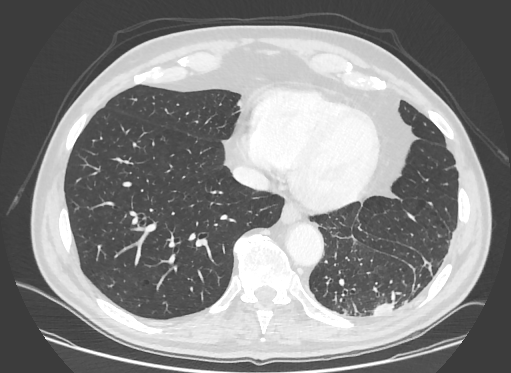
CT of the chest with intravenous contrast, axial slice, lung window settings.
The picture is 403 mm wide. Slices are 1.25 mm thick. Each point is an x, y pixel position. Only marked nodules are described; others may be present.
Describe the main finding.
There is a solid lesion in the left lower lobe, posteriorly, measuring about 1.8 x 1.0 cm.
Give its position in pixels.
Position: (382, 310).